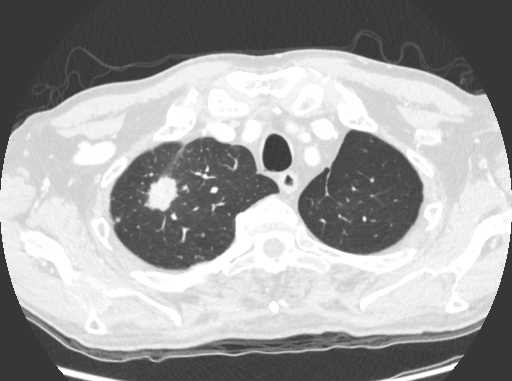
CT of the chest, contrast-enhanced, whole-chest slice followed by magnified views.
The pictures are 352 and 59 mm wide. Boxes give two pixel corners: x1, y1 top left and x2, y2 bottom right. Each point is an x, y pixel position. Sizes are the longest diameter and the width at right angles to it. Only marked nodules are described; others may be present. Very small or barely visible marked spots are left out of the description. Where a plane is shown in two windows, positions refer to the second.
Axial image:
This slice shows two pulmonary nodules. (1) 4 mm nodule in the upper zone of the right lung, close to the pleura, at (118, 220). (2) 28 by 21 mm solid mass in the right apical zone, abutting the pleura, within x1=145 y1=175 x2=177 y2=212.
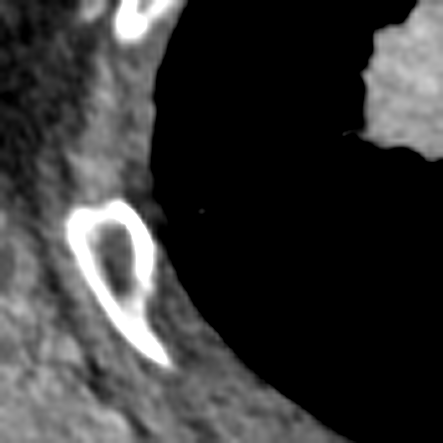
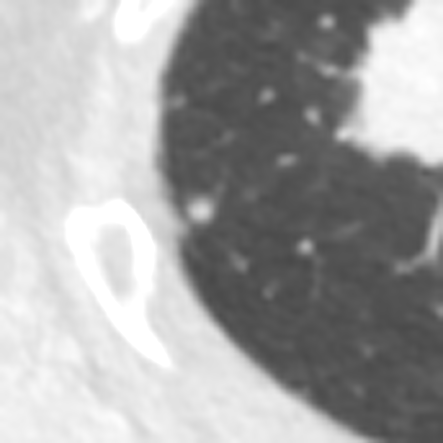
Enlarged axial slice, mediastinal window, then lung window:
Nodule in the lung, subpleural, about 4 mm. Position: x1=191 y1=201 x2=215 y2=226.
Summary: Two nodules are seen on these slices in the right lung.